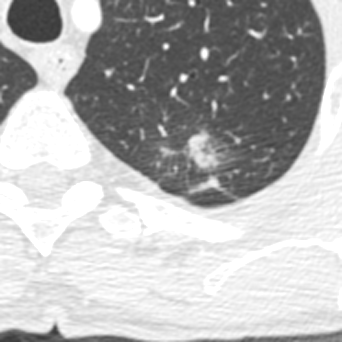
Thoracic CT, series of four enlarged axial images, cranial to caudal, lung window (level -600, width 1500 HU).
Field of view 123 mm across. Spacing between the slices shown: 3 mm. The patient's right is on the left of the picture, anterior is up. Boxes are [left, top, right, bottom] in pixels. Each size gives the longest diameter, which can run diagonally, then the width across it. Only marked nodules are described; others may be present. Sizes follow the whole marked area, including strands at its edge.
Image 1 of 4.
A solid nodule is seen in the lung; it measures about 10 by 8 mm on this slice. It lies within [195, 140, 214, 164].
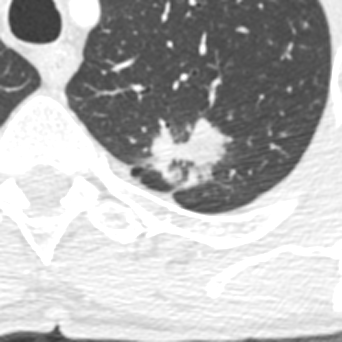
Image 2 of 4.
There is an irregularly shaped solid nodule in the lung, surrounded by aerated lung, measuring about 28 by 22 mm. It is of uniform soft-tissue density and hides the vessels within it. Position: [149, 120, 223, 179].
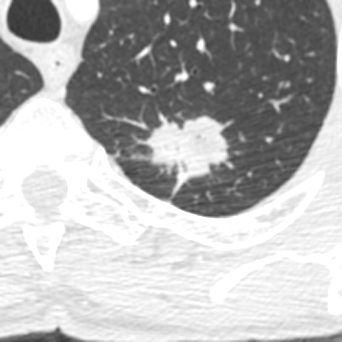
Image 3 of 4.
A solid nodule is seen in the lung, away from the chest wall; it measures about 27 by 20 mm on this slice. Position: [149, 120, 223, 174].
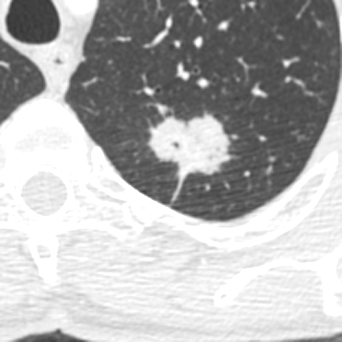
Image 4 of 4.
A solid nodule is seen in the lung, away from the chest wall; it measures about 26 by 19 mm on this slice. Its bounding box is [153, 120, 225, 170].
Conclusion: Solid nodule in the lung, up to 28 mm on these images.